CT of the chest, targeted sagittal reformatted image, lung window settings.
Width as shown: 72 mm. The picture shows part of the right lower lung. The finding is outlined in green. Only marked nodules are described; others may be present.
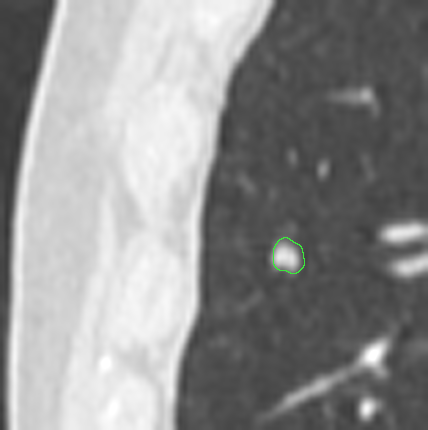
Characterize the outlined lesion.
There is a nodule in the right lower lung, measuring about 0.6 x 0.5 cm.